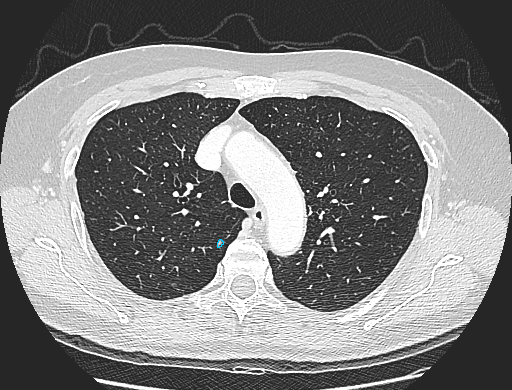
CT of the chest, transverse slice at the level of the upper lung zones, lung window settings.
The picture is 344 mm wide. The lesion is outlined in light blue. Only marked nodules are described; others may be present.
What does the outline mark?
This slice shows a nodule of about 0.4 x 0.3 cm in the right upper lung.